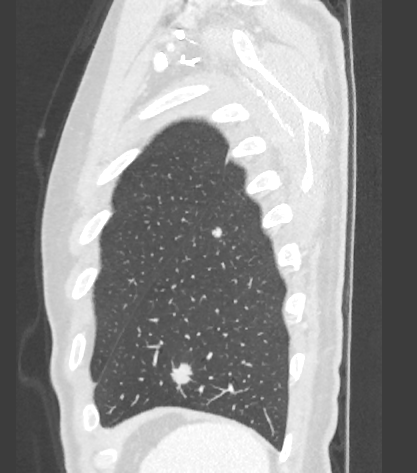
Thoracic CT, contrast-enhanced, sagittal reformat, lung window (level -600, width 1600 HU).
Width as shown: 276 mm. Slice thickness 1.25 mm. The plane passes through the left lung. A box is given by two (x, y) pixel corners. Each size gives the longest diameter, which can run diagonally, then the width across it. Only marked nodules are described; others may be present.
- Findings: This plane shows two pulmonary nodules. (1) Solid pulmonary nodule, 15 x 12 mm, in the left lower lung, within (172, 364)-(190, 383). (2) 7 mm pulmonary nodule in the left mid lung, within (212, 228)-(221, 236).